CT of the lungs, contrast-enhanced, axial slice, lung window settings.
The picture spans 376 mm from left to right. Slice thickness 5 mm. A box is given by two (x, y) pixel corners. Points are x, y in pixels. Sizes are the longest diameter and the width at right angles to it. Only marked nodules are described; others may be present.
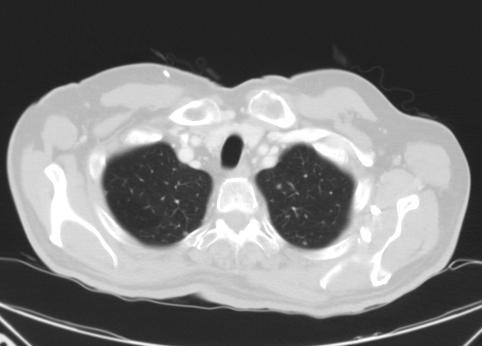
On this image: There are four pulmonary nodules on this slice. (1) Lung nodule, 0.4 x 0.2 cm, in the upper zone of the right lung, abutting the pleura, at (106, 192). (2) Lung nodule, 0.5 x 0.4 cm, in the upper zone of the right lung, posteriorly, against the mediastinum or hilum, within (182, 231)-(188, 235). (3) 0.6 x 0.3 cm lung nodule in the left upper lung, away from the chest wall, at (279, 186). (4) Lung nodule, 0.5 x 0.4 cm, in the upper zone of the left lung, posterior, peripheral, within (301, 240)-(307, 245).
IMPRESSION: Multiple pulmonary nodules in both lungs, up to 0.6 cm here.